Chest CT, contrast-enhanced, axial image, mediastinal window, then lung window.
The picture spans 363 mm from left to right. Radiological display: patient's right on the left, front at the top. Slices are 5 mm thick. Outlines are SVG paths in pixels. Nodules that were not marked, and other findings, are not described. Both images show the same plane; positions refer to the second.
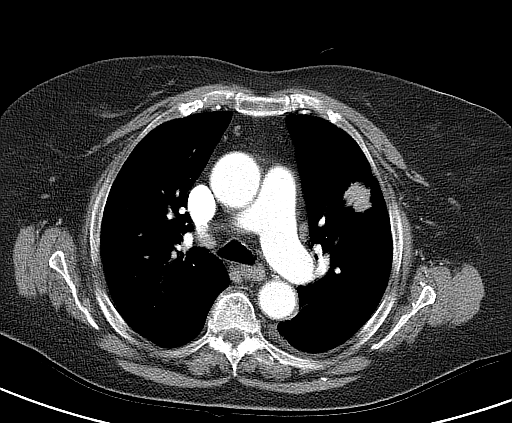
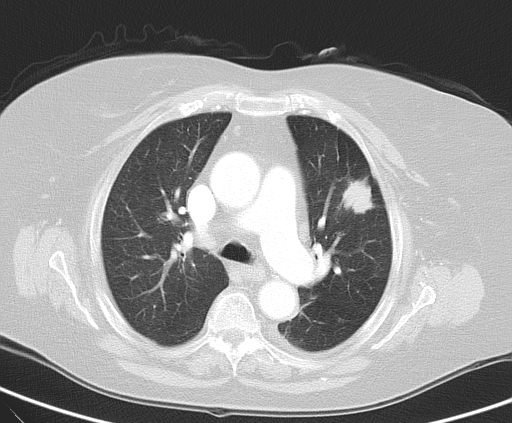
On this image: This slice shows a solid nodule of about 2.5 x 2.0 cm in the left lung, subpleural. Distance to the pleura is about 6 mm. Its outline runs through M365 181H355L350 184L346 190L344 197V203L346 207L351 208L356 215L366 211L371 206V193Z.
IMPRESSION: Solid nodule in the left lung, 2.5 cm.